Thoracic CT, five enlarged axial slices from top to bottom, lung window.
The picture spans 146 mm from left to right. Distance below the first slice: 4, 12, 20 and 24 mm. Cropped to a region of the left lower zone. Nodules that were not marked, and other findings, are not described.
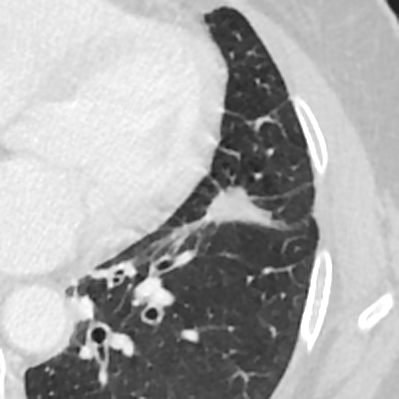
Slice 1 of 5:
Irregularly shaped solid nodule in the lower zone of the left lung, about 2.6 x 1.4 cm. It is of uniform soft-tissue density and hides the vessels within it.
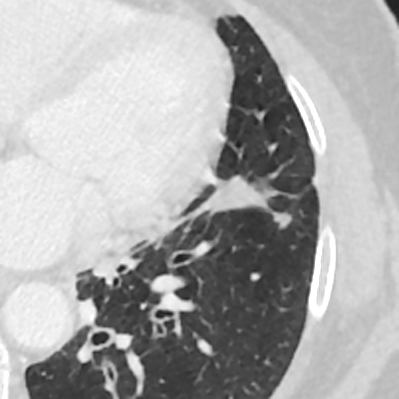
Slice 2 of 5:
A solid nodule is seen in the left lower lung; it measures about 2.8 x 1.5 cm on this slice.
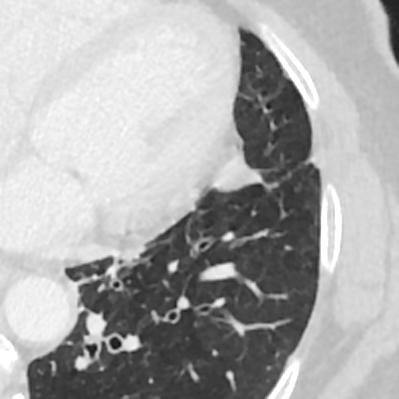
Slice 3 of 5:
This slice shows a solid nodule of about 2.1 x 1.8 cm in the left lower lung.
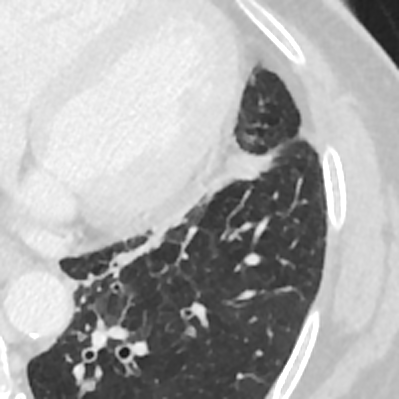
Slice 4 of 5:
There is a solid nodule in the left lower lung, measuring about 1.9 x 1.3 cm.
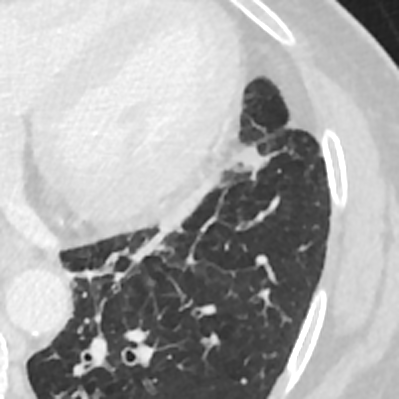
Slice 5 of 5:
There is a solid nodule in the left lower zone, measuring about 1.3 x 1.0 cm.
Summary: Solid nodule in the left lower zone, up to 2.8 cm on these images.